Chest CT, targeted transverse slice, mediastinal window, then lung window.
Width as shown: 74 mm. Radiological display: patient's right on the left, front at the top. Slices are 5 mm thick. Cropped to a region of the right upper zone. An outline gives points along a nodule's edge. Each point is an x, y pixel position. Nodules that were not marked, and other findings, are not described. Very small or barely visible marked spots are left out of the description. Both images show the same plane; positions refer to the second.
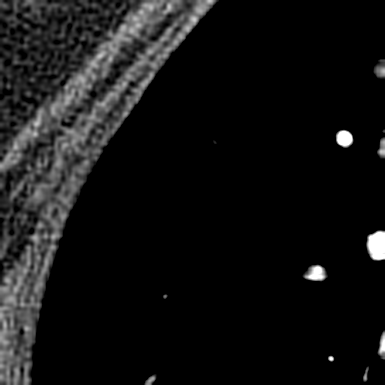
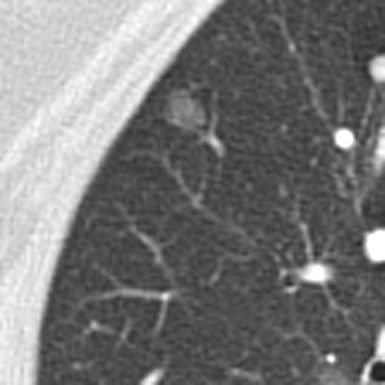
{"findings": "Nodule in the right upper zone, close to the pleura, about 1.1 x 0.8 cm.", "appearance": "It lies about 3 mm from the chest wall pleura.", "position": "(173, 85) (164, 93) (164, 117) (174, 131) (193, 138) (207, 126) (207, 108) (192, 89).", "impression": "Right upper lung: nodule, 1.1 cm."}